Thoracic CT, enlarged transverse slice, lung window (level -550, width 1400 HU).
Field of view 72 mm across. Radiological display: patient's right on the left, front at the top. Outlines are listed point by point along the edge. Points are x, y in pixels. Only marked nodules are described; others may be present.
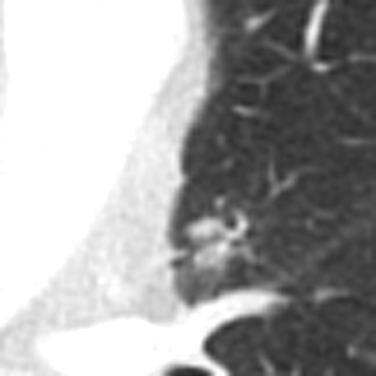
Findings: There is an irregular nodule or cluster of touching nodules in the lung, against the mediastinum or hilum, measuring about 11 by 9 mm. Its edge follows (223, 218) (205, 219) (191, 229) (191, 239) (204, 248) (203, 273) (220, 268) (234, 249) (230, 242) (215, 244) (226, 229).